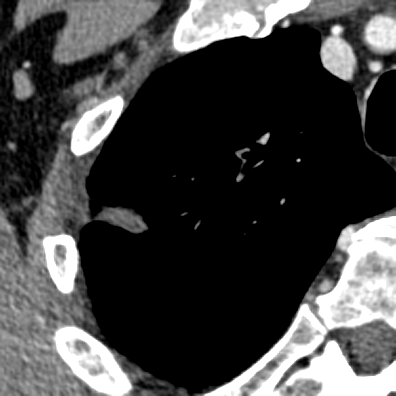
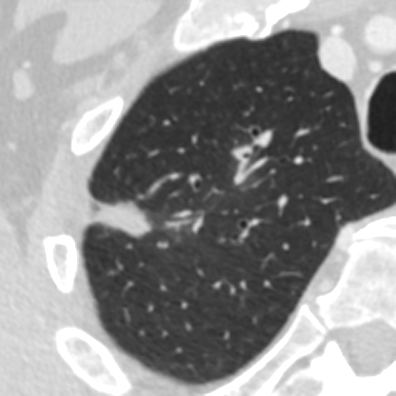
Thoracic CT, targeted transverse slice, mediastinal window, then lung window.
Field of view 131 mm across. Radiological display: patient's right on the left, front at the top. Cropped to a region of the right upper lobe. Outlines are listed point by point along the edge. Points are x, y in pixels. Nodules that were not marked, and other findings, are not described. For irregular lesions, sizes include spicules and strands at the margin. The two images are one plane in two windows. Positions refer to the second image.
- Findings: A solid lesion is seen in the right upper lobe, abutting the pleura; it measures about 3.1 x 2.4 cm on this slice.
- Position: Its edge follows (99, 156) (82, 188) (80, 242) (84, 229) (94, 224) (109, 224) (125, 233) (146, 235) (151, 225) (136, 205) (131, 202) (113, 202) (104, 206) (94, 201) (92, 173) (102, 155).
- Impression: Solid lesion in the right upper lobe, 3.1 cm.